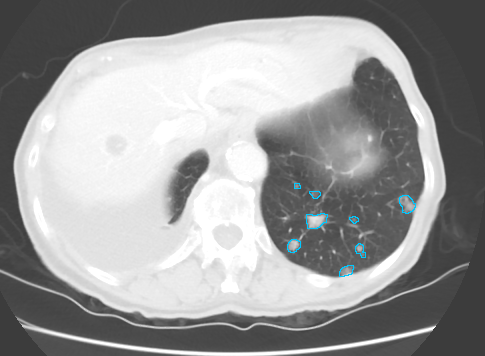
Thoracic CT with intravenous contrast, axial slice, lung window.
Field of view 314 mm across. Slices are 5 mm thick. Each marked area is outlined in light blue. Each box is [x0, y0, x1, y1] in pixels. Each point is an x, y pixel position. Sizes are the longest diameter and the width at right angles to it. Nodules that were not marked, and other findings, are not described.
Description: At least eight nodules are seen on this slice. (1) 9 x 7 mm lung nodule in the basal zone of the left lung, posteriorly, peripheral, within [288, 240, 299, 251]. (2) Lung nodule, 3 mm, in the left basal zone, surrounded by aerated lung, at (296, 185). (3) Lung nodule, 6 x 4 mm, in the basal zone of the left lung, within [310, 192, 319, 197]. (4) Solid lung nodule, 14 x 10 mm, in the left basal lung, posteriorly, within [307, 214, 326, 227]. (5) 10 x 6 mm lung nodule in the left basal zone, posteriorly, against the costal pleura, within [340, 266, 352, 275]. (6) 5 x 3 mm lung nodule in the left basal lung, posterior, away from the chest wall, within [350, 217, 357, 222]. (7) Cluster of touching nodules or irregular nodule, 9 x 5 mm, in the left basal zone, posterior, within [356, 244, 364, 256]. (8) Lung nodule, 11 x 9 mm, in the left basal zone, in contact with the chest wall pleura, within [400, 196, 414, 212].
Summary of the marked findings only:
Multiple pulmonary nodules in the left lung, up to 14 mm here.